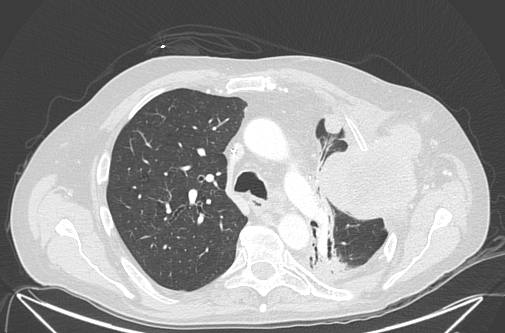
CT of the lungs, contrast-enhanced, whole-chest slice followed by magnified views.
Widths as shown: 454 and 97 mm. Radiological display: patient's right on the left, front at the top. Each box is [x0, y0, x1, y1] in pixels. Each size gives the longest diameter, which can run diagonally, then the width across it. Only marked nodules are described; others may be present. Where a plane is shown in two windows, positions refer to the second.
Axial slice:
Solid lung nodule in the left lung, anterior, about 2.0 x 1.9 cm. Location on the image: [325, 114, 345, 133].
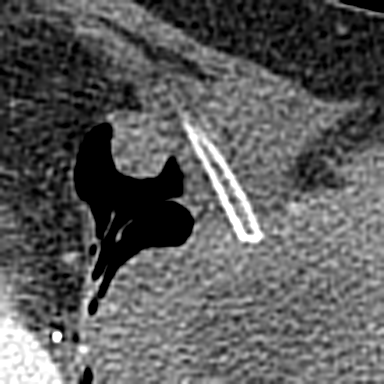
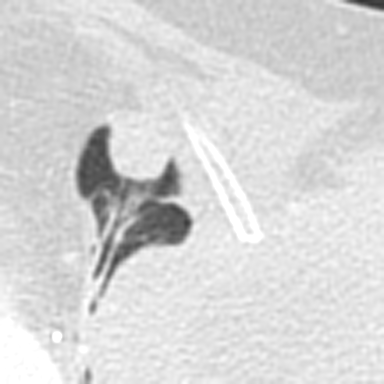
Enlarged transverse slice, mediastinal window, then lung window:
About 2.0 x 1.9 cm here. On the soft-tissue window it remains visible, about 40 HU. Location on the image: [110, 110, 184, 180].
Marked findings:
Solid lung nodule in the left lung, up to 2.0 cm on these images.